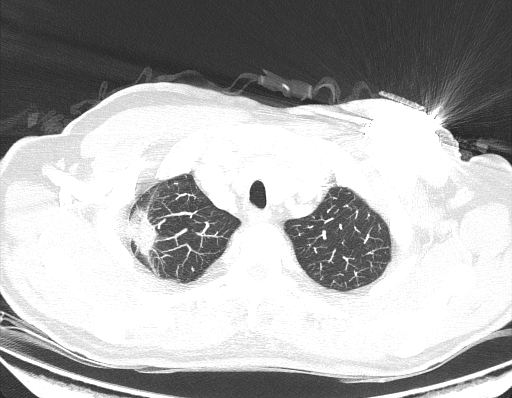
Chest CT with intravenous contrast, axial MIP over 12 mm, lung window (level -550, width 1400 HU).
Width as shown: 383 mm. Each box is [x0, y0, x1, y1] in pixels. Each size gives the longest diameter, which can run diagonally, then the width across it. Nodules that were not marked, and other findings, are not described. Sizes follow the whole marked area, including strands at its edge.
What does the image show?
An irregular solid mass is seen in the right upper lobe; it measures about 43 x 33 mm on this projection.
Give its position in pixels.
Its bounding box is [121, 207, 162, 262].